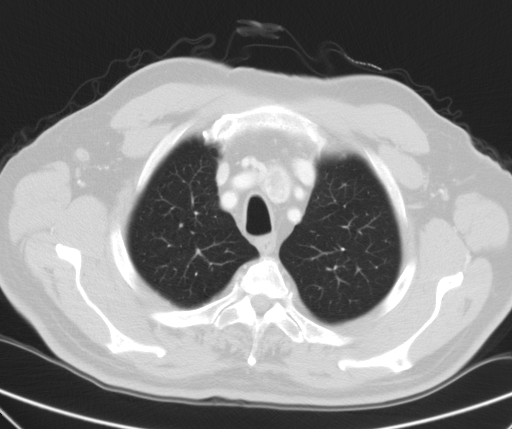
Thoracic CT, contrast-enhanced, series of six axial images, cranial to caudal, lung window (level -450, width 1500 HU).
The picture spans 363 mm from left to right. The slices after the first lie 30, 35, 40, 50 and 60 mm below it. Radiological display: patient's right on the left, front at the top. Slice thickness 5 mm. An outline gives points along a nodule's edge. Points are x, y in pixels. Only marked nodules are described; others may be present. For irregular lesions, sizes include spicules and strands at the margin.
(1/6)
No marked nodule on this slice.
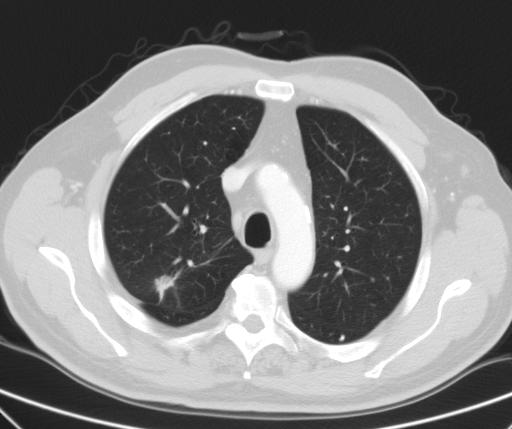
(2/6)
Solid mass in the upper zone of the right lung, posterior, about 18 x 15 mm. Its outline runs through (169, 276) (163, 276) (159, 279) (155, 279) (154, 284) (155, 288) (160, 294) (160, 300) (162, 299) (164, 292) (169, 287) (174, 286) (173, 283) (174, 279).
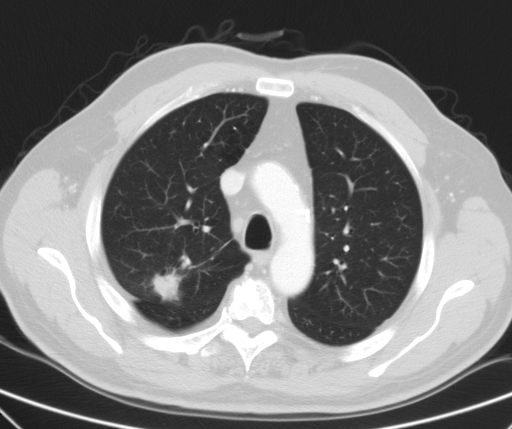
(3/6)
About 19 x 18 mm here. Its outline runs through (173, 274) (164, 277) (159, 276) (153, 282) (155, 290) (164, 299) (174, 295) (176, 292) (178, 284) (177, 278).
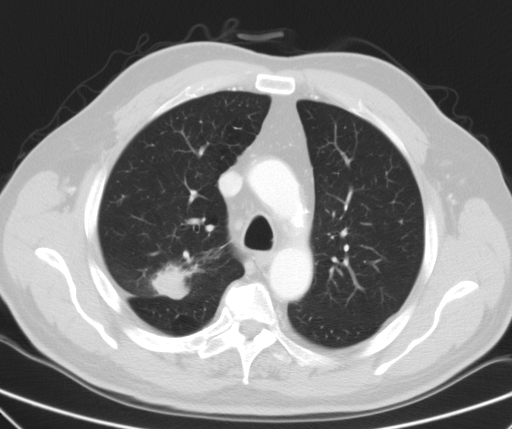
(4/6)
It measures about 29 x 24 mm on this slice. Its edge follows (168, 267) (163, 273) (158, 274) (158, 277) (153, 281) (153, 287) (160, 294) (178, 299) (186, 293) (182, 286) (182, 280) (186, 275) (190, 275) (191, 273) (181, 272) (175, 267).
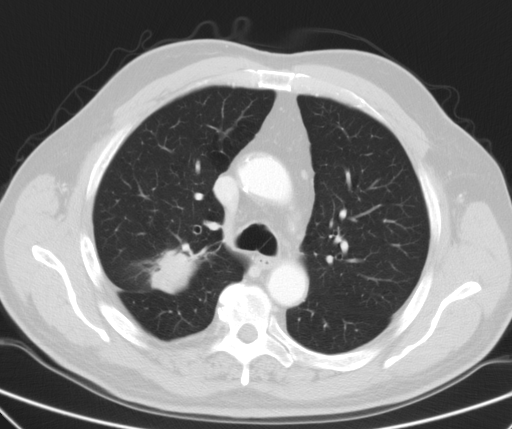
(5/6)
It measures about 34 x 26 mm on this slice. Its outline runs through (175, 251) (170, 251) (159, 263) (160, 269) (154, 271) (151, 280) (153, 287) (160, 288) (168, 293) (172, 293) (175, 289) (185, 284) (192, 268) (192, 260) (179, 252) (176, 254).
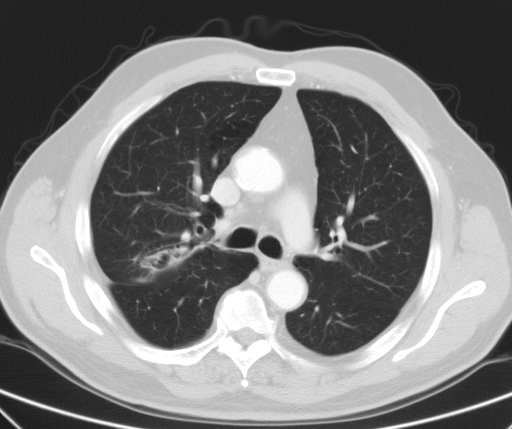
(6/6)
It measures about 22 x 11 mm on this slice. Its outline runs through (191, 250) (187, 246) (178, 248) (174, 256) (172, 254) (170, 255) (165, 267) (173, 268) (179, 265) (191, 255) (192, 253).
Impression: Solid mass in the right upper zone, up to 34 mm on these images.